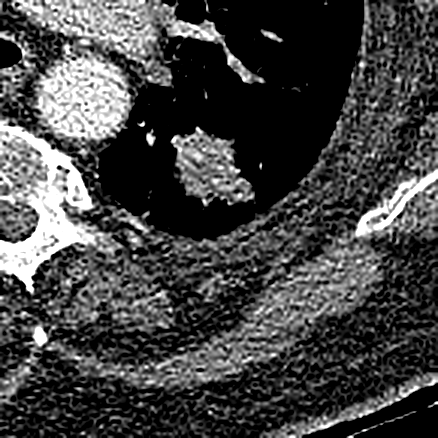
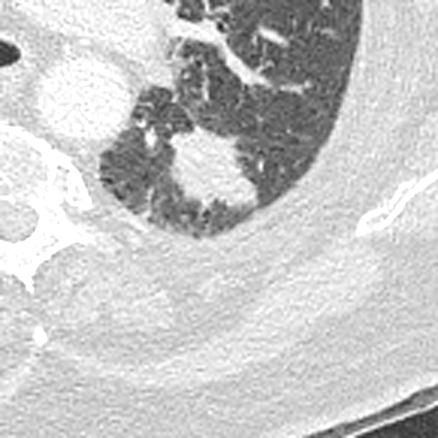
CT of the lungs, targeted transverse slice, shown in a soft-tissue window and a lung window.
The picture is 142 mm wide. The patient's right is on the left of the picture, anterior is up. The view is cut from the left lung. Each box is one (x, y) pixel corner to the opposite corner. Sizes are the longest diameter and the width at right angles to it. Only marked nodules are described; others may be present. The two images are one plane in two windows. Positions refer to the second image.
This slice shows a solid mass of about 37 x 26 mm in the left lung. On the soft-tissue window it remains visible, about 20 HU. Location on the image: (169, 124) to (259, 210).